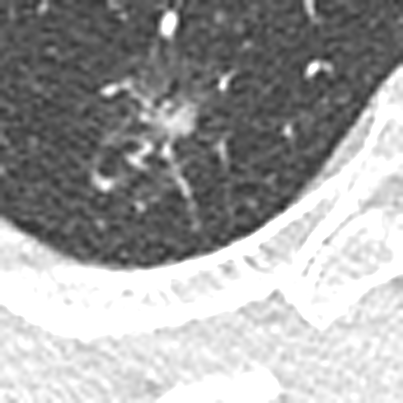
Chest CT, targeted axial slice, lung window.
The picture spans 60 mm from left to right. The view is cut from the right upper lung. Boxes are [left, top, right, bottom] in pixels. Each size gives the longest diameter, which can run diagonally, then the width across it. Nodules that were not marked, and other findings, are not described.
- Findings: A subsolid lung nodule is seen in the right upper lung; it measures about 0.8 x 0.7 cm on this slice. This slice passes near its upper edge.
- Position: Its bounding box is [150, 98, 200, 144].